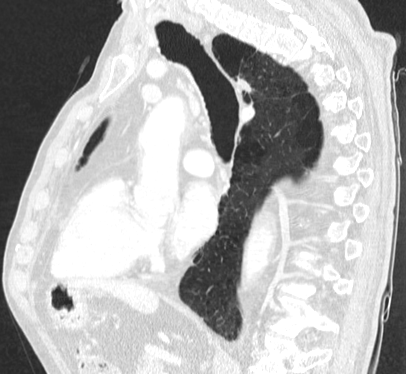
Chest CT, sagittal reformat, lung window.
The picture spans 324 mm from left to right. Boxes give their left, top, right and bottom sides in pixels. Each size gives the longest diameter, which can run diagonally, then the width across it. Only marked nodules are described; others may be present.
There is an ovoid solid nodule in the lung, measuring about 1.4 x 0.8 cm. It is of uniform soft-tissue density and hides the vessels within it. It lies within left=238, top=80, right=251, bottom=90.